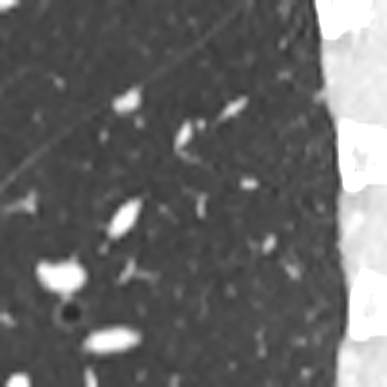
Chest CT, sagittal reconstruction, magnified, lung window.
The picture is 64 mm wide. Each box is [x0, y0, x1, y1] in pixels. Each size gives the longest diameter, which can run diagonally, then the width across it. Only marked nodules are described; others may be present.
Description: A nodule is seen in the lung; it measures about 5 mm on this plane. Location on the image: [116, 91, 138, 114].